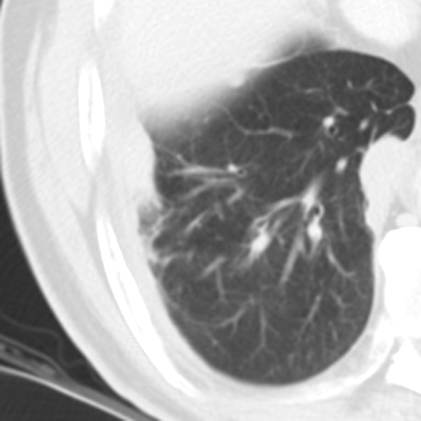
CT of the lungs, four magnified axial slices from top to bottom, lung window settings.
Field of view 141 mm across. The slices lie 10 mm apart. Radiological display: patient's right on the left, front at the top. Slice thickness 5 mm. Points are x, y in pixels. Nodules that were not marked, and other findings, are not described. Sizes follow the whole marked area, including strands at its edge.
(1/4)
Two lesions are seen on this slice. (1) 3.7 x 1.0 cm elongated opacity, at (142, 165). (2) Solid lesion, 3.5 x 1.4 cm, at (379, 174).
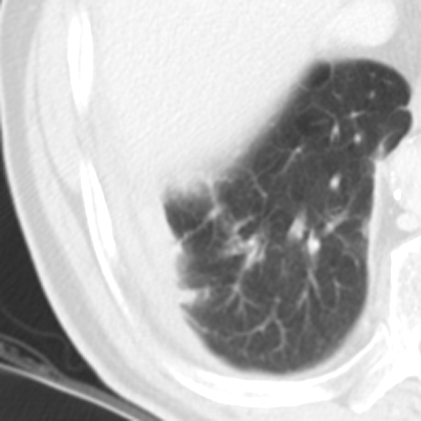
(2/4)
An elongated opacity is seen in the lung; it measures about 4.2 x 1.2 cm on this slice.
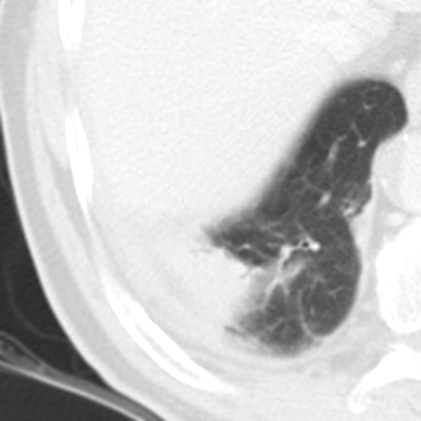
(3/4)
There is an irregular mass or group of merging nodules in the lung, measuring about 6.1 x 3.3 cm.
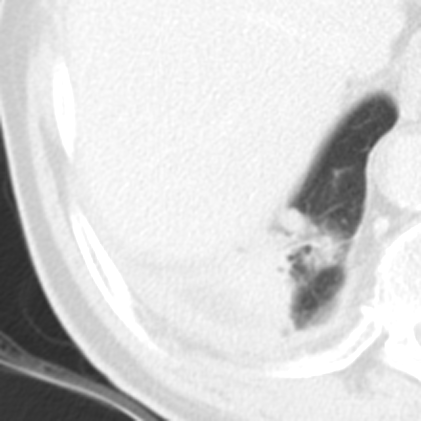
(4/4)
An irregular mass or group of merging nodules is seen in the lung; it measures about 6.4 x 4.1 cm on this slice.
Conclusion: These slices show multiple lesions.